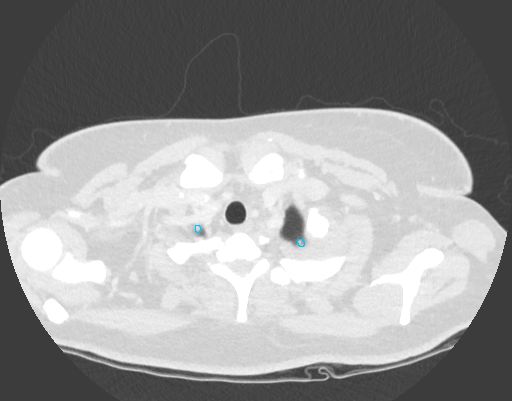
CT of the chest, axial image, lung window.
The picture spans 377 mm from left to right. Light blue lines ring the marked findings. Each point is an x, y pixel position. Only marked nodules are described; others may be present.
Description: This slice shows two pulmonary nodules. (1) 0.4 x 0.3 cm nodule in the right upper zone, in contact with the chest wall pleura, at (197, 227). (2) 0.5 x 0.4 cm nodule in the left upper lung, abutting the pleura, at (301, 243).
Impression: Multiple pulmonary nodules in both lungs, up to 0.5 cm here.